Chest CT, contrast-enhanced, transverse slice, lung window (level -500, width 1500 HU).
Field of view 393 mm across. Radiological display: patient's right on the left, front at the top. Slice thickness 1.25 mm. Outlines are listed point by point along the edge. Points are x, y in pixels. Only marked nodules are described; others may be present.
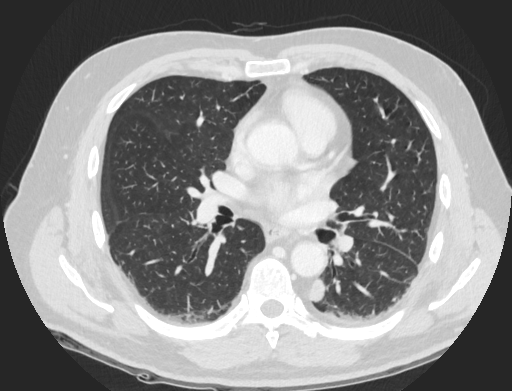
There is a solid nodule in the mid zone of the left lung, posterior, against the mediastinum or hilum, measuring about 17 x 11 mm. It is dense throughout, with no ground-glass part. Its edge follows 319,280 316,280 312,287 312,291 310,295 311,300 319,300 323,296 324,287 322,282.